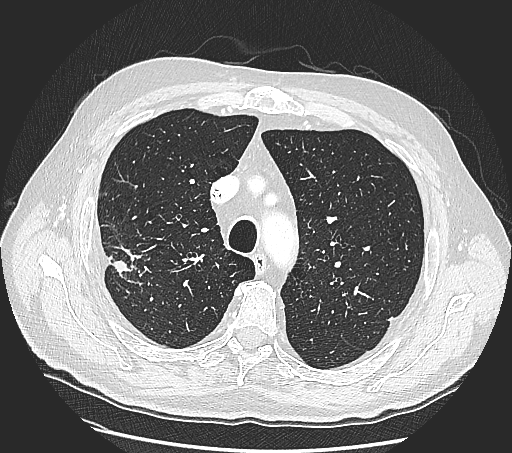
Thoracic CT, four axial slices from top to bottom, lung window settings.
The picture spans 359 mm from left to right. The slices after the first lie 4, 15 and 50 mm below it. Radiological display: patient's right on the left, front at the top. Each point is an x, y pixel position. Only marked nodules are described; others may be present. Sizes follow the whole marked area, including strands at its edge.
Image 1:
This slice shows a solid mass of about 1.4 x 0.9 cm in the right upper lobe. This slice passes near its upper edge. It lies at (121, 267).
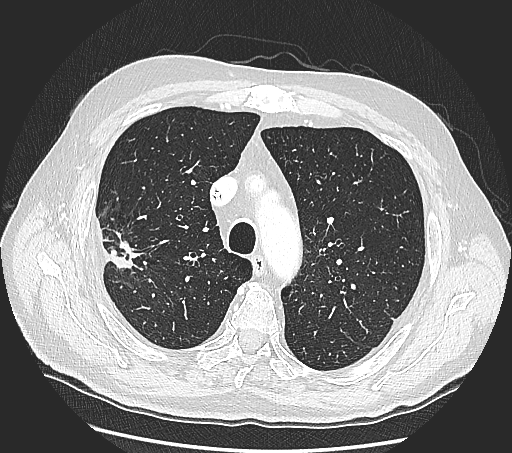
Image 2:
The mass measures about 2.6 x 1.9 cm here. It is larger on the slices below. It lies at (125, 261).
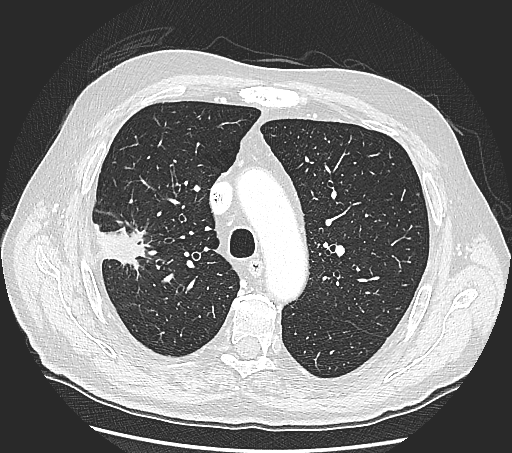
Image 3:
It measures about 4.4 x 3.6 cm on this slice. Position: (125, 249).
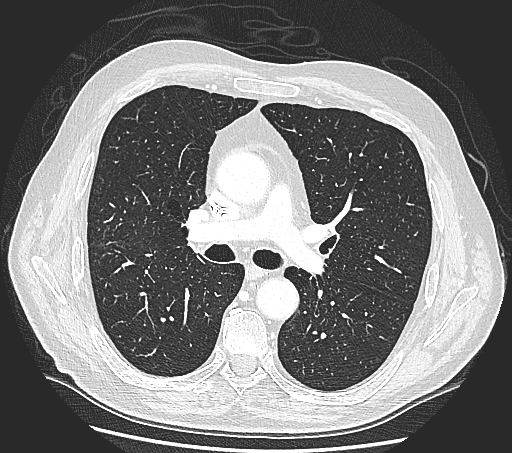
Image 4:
No marked nodule on this slice.
Summary: Solid mass in the right upper lobe. It measures 4.4 x 3.6 cm on its widest slice and 25 mm from top to bottom, volume about 11 mL.